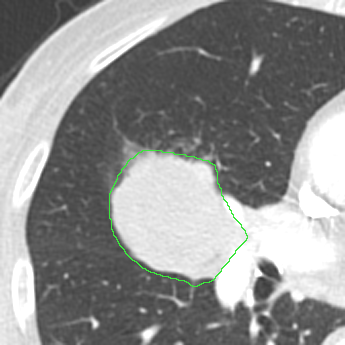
Thoracic CT, magnified axial image, lung window settings.
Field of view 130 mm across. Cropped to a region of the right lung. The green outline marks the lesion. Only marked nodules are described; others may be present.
FINDINGS: A solid mass is seen in the right lung; it measures about 54 x 45 mm on this slice. It is of uniform soft-tissue density and hides the vessels within it.